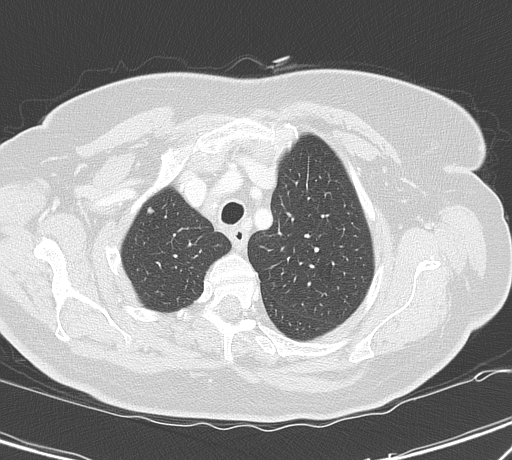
Chest CT, transverse slice, lung window (level -600, width 1600 HU).
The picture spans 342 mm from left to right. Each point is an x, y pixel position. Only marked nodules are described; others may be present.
- Findings: There is a nodule in the right upper lung, anteriorly, close to the pleura, measuring about 0.5 x 0.5 cm.
- Position: (150, 211).
- Impression: Nodule in the upper zone of the right lung, 0.5 cm.